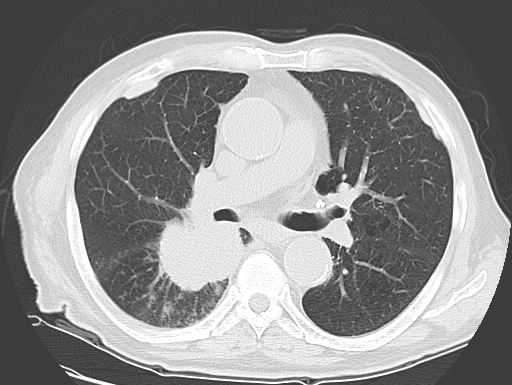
CT of the lungs, whole-chest slice followed by magnified views.
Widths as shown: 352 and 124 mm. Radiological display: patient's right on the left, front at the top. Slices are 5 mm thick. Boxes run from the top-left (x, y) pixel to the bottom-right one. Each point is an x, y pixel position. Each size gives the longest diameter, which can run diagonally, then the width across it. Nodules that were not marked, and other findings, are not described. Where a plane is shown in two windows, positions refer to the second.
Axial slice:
Three lesions are seen on this slice. (1) 4 mm lung nodule in the right mid zone, posteriorly, at (152, 297). (2) Solid lung nodule, 7 mm, in the right mid zone, posteriorly, within (163, 304) to (172, 314). (3) 61 by 57 mm solid mass in the right mid lung, against the mediastinum or hilum, within (159, 210) to (244, 293).
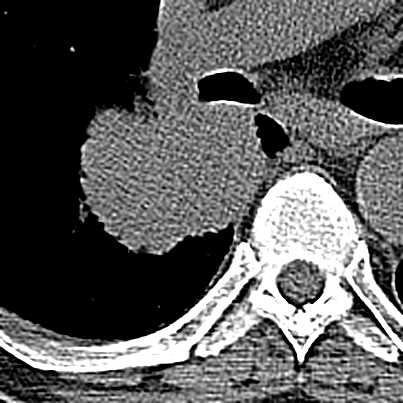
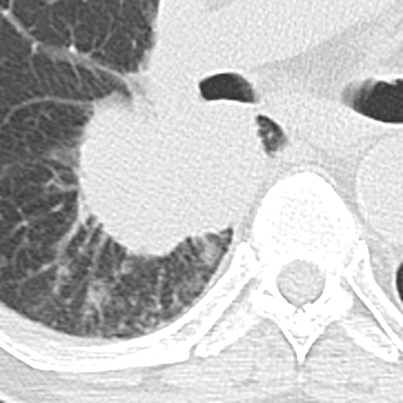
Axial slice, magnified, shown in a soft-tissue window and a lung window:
Three lesions are seen on this slice. (1) Lung nodule, 4 mm, in the right lung, within (58, 267) to (69, 276). (2) Solid lung nodule, 7 mm, in the right lung, within (87, 286) to (108, 308). (3) Solid mass, 61 by 57 mm, in the right mid lung, abutting the mediastinal or hilar structures, within (78, 76) to (268, 262).
IMPRESSION: These slices show multiple lesions in the right lung.